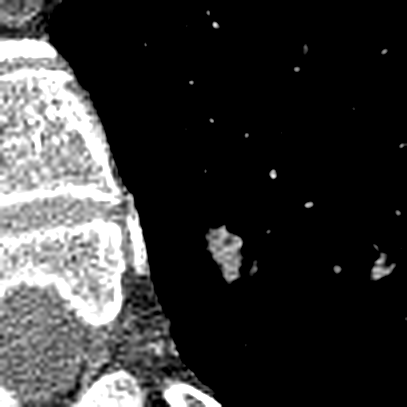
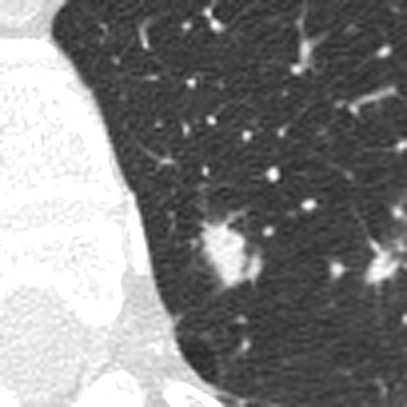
CT of the chest, multiplanar views of a pulmonary nodule.
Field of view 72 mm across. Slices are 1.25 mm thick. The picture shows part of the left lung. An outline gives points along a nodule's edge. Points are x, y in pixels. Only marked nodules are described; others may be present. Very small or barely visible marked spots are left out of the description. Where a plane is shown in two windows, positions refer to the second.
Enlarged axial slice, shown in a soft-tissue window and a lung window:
There are two pulmonary nodules on this slice. (1) 13 by 10 mm solid pulmonary nodule in the left lung, surrounded by aerated lung, outline 205,224 204,245 225,290 253,282 266,269 246,237 225,220. (2) 8 by 5 mm solid pulmonary nodule in the left lung, outline 389,248 372,260 369,286 386,281 400,267.
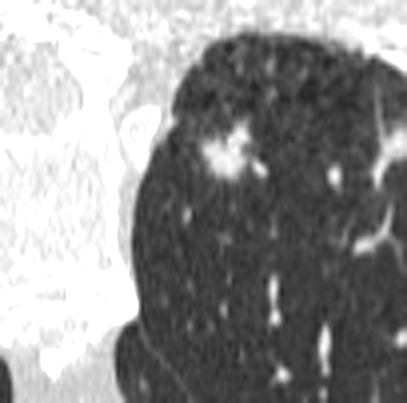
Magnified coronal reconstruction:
This plane shows a solid pulmonary nodule of about 10 by 9 mm in the left lung. Its edge follows 207,142 204,154 215,178 244,180 254,162 250,138 223,136.
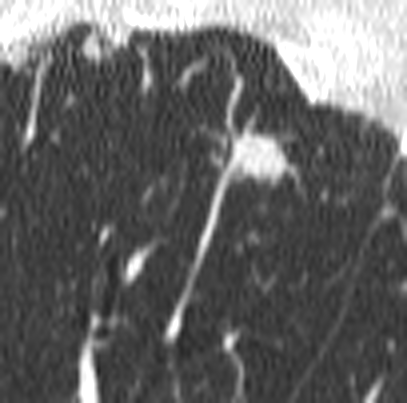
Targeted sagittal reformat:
This plane shows a solid pulmonary nodule of about 12 by 9 mm in the left lung. Its outline runs through 223,178 270,181 290,162 277,137 243,136 234,145.
IMPRESSION: Two nodules are seen on these slices in the left lung.